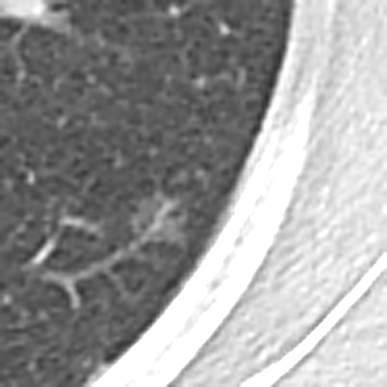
CT of the lungs, axial image, magnified, lung window settings.
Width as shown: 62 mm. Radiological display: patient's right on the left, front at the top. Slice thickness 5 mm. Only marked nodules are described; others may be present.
Description: There is a nodule in the lung, measuring about 10 x 8 mm.